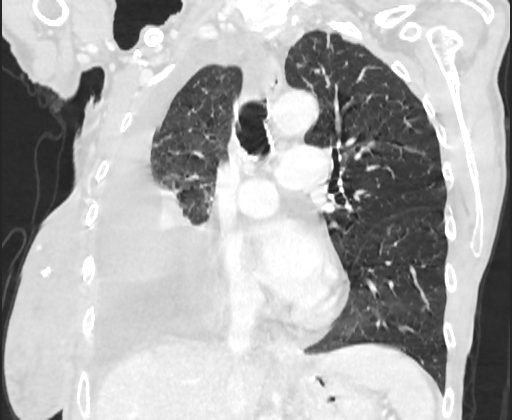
Thoracic CT, contrast-enhanced, coronal reformatted image, lung window (level -500, width 1500 HU).
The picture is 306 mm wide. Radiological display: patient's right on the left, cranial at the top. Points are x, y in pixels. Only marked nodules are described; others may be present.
This plane shows a pulmonary nodule of about 2 mm. It lies at (299, 66).